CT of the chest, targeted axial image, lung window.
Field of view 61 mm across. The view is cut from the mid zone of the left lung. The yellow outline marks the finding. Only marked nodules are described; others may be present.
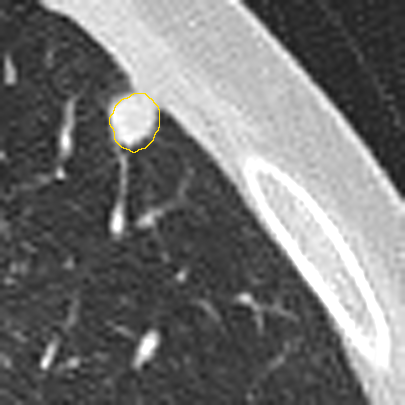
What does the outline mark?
This slice shows a solid lung nodule of about 8 mm in the mid zone of the left lung, against the costal pleura.